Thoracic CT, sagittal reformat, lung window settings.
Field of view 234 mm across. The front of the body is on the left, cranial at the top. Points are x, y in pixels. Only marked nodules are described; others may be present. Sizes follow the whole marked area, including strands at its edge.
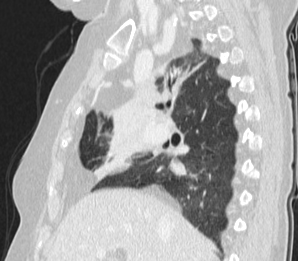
This plane shows an irregularly shaped solid mass of about 92 by 37 mm in the lung. It is dense throughout, with no ground-glass part. It lies at (131, 120).